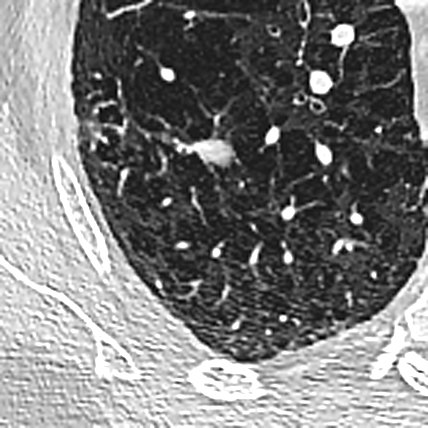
Thoracic CT, series of seven enlarged axial images, cranial to caudal, lung window (level -450, width 1500 HU).
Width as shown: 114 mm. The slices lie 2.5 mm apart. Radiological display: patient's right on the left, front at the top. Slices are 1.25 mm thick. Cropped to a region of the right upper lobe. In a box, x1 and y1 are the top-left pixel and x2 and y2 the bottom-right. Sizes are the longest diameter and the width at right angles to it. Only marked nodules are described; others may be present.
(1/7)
There is a solid pulmonary nodule in the right upper lobe, measuring about 11 x 8 mm. It is larger on the slices below. It lies within x1=198 y1=140 x2=237 y2=169.
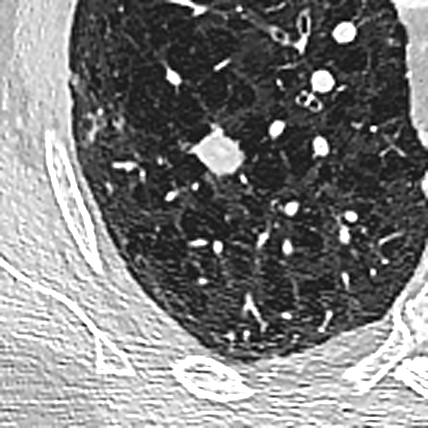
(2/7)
This slice shows a solid pulmonary nodule of about 15 x 13 mm in the right upper lobe. Its bounding box is x1=191 y1=126 x2=246 y2=175.
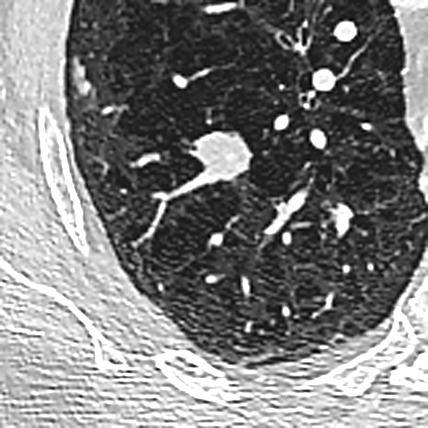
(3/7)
This slice shows a solid pulmonary nodule of about 17 x 14 mm in the right upper lobe, away from the chest wall. It is of uniform soft-tissue density and hides the vessels within it. Position: x1=192 y1=132 x2=251 y2=180.
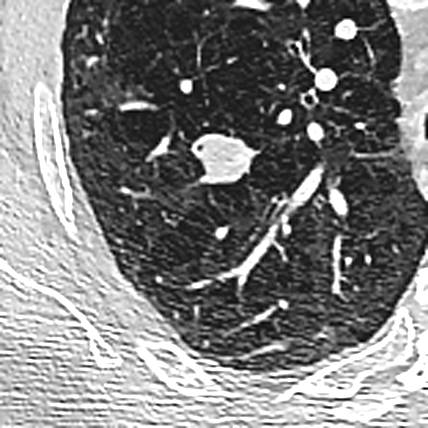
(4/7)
There is a solid pulmonary nodule in the right upper lobe, away from the chest wall, measuring about 17 x 14 mm. Position: x1=192 y1=134 x2=256 y2=183.
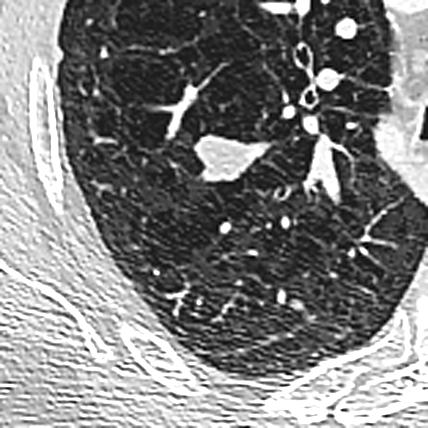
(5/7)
This slice shows a solid pulmonary nodule of about 21 x 14 mm in the right upper lobe, surrounded by aerated lung. Location on the image: x1=198 y1=135 x2=272 y2=186.
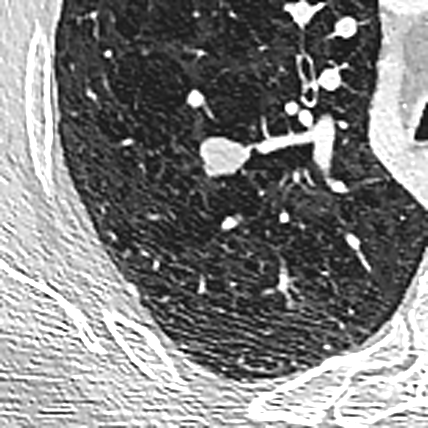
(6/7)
Solid pulmonary nodule in the right upper lobe, about 14 x 11 mm. It lies within x1=200 y1=137 x2=251 y2=177.
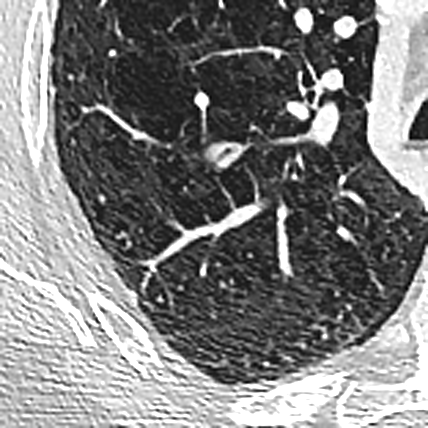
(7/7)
There is a solid pulmonary nodule in the right upper lobe, measuring about 12 x 7 mm. This slice passes near its lower edge. Location on the image: x1=206 y1=143 x2=249 y2=169.
IMPRESSION: Solid pulmonary nodule in the right upper lobe. It has a volume of about 2.1 mL and a craniocaudal extent of 16 mm.